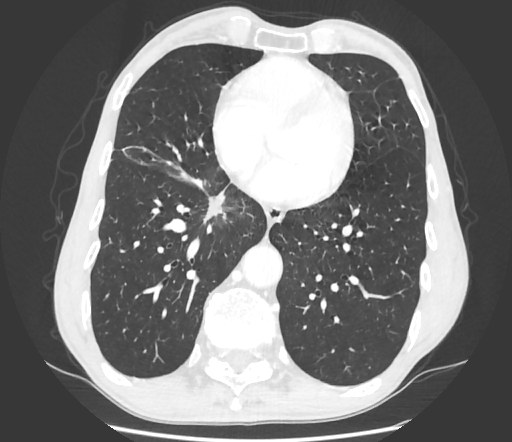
Thoracic CT, axial image, lung window (level -600, width 1500 HU).
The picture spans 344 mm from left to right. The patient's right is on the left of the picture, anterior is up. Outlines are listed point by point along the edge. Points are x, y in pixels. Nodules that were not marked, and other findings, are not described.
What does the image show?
This slice shows a solid nodule of about 17 by 11 mm in the right lower zone.
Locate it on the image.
Its outline runs through 220,198 210,198 209,211 206,219 209,219 212,215 215,215 219,210 221,210.